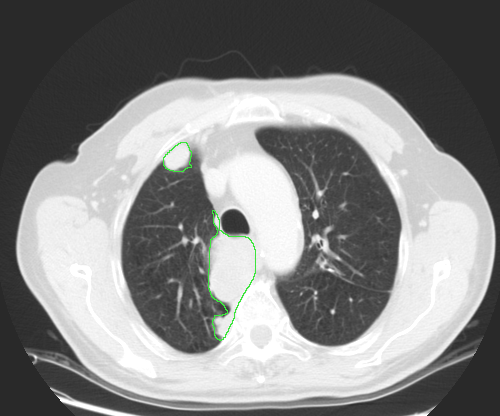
Chest CT with intravenous contrast, axial slice, lung window settings.
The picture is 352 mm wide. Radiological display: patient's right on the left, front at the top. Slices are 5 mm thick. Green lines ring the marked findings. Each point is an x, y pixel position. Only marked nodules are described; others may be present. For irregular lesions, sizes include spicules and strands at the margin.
At least two lesions are seen on this slice. (1) Solid lesion, 22 by 18 mm, in the upper zone of the right lung, anterior, at (178, 159). (2) 90 by 33 mm irregular mass or group of merging nodules in the right upper lobe, abutting the mediastinal or hilar structures, at (232, 259).